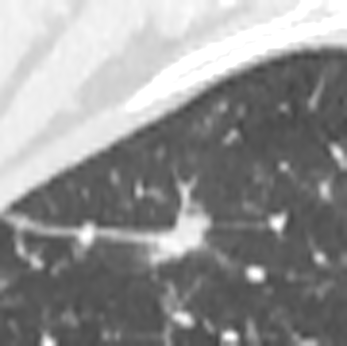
CT of the lungs, magnified sagittal reconstruction, lung window settings.
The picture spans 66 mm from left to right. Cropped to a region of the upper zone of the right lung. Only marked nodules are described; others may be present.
Description: A solid lesion is seen in the right upper lung; it measures about 11 x 6 mm on this plane.